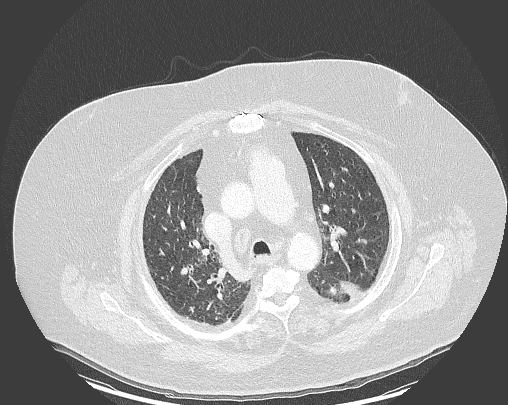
CT of the chest with intravenous contrast, axial image, lung window.
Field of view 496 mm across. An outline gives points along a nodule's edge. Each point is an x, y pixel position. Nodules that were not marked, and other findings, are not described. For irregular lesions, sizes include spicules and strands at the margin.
Solid mass in the left lung, posteriorly, about 37 by 19 mm. Its outline runs through 331,288 333,295 335,295 338,291 339,293 345,293 349,299 356,299 368,290 345,281 339,281 340,288 338,290 334,287.